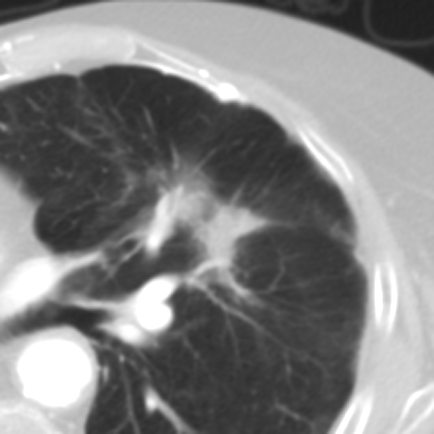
CT of the lungs, magnified transverse slice, lung window (level -450, width 1500 HU).
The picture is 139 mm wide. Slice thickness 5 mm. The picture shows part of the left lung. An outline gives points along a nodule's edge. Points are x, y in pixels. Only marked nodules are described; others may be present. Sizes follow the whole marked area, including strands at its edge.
Findings: This slice shows a group of merging nodules or irregular mass of about 40 by 36 mm in the left lung. Its edge follows 168,190 149,229 147,251 157,252 178,227 185,227 190,240 219,263 218,280 236,288 234,247 268,223 251,210 221,205 205,185.